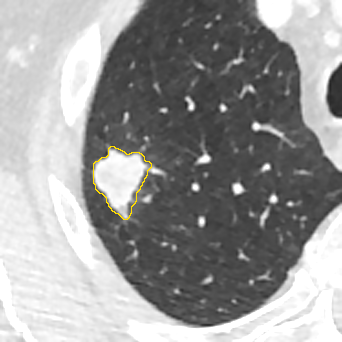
CT of the lungs, transverse slice, magnified, lung window.
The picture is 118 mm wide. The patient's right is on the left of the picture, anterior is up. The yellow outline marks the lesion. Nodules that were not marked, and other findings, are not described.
Findings: This slice shows a solid nodule of about 24 by 20 mm in the lung.
Conclusion: Solid nodule in the lung, 24 mm.